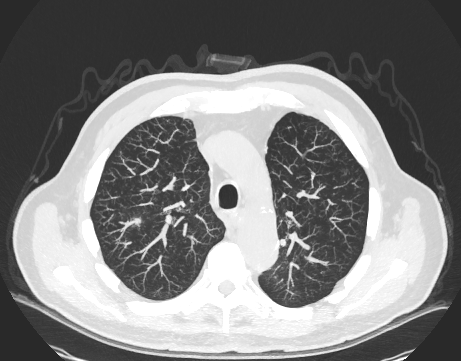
Thoracic CT, non-contrast, 10 mm axial MIP, lung window (level -550, width 1400 HU).
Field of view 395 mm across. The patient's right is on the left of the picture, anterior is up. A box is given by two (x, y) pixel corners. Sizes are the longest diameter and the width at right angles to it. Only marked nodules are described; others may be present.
{"findings": "A solid nodule is seen in the right upper lung; it measures about 8 mm on this projection.", "position": "Its bounding box is (133, 218)-(142, 224).", "impression": "8 mm solid nodule in the upper zone of the right lung."}